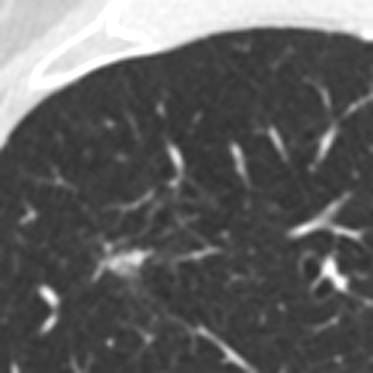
Chest CT, four enlarged axial slices from top to bottom, lung window.
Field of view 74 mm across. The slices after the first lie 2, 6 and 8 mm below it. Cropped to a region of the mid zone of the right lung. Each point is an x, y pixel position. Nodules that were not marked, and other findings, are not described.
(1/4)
A solid nodule is seen in the right mid lung; it measures about 0.8 x 0.6 cm on this slice. This slice passes near its upper edge. It lies at (130, 266).
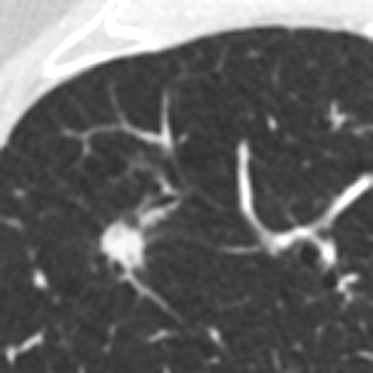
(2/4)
At this level it is about 1.0 x 0.9 cm.
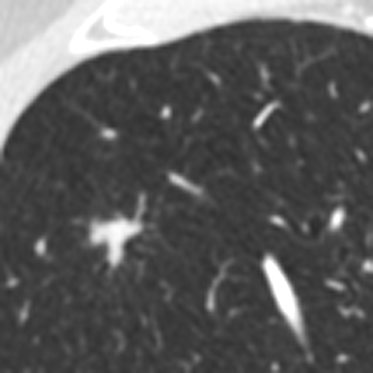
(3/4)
It measures about 1.0 x 0.6 cm on this slice.
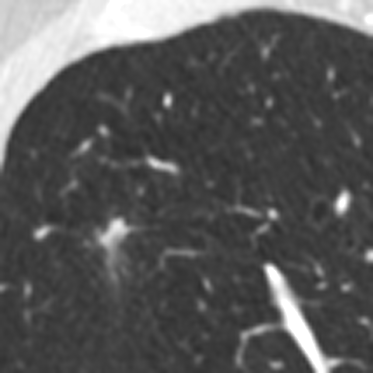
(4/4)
At this level it is about 0.5 x 0.4 cm. This slice passes near its lower edge. Position: (120, 228).
Impression: Solid nodule in the right mid lung, up to 1.0 cm on these images.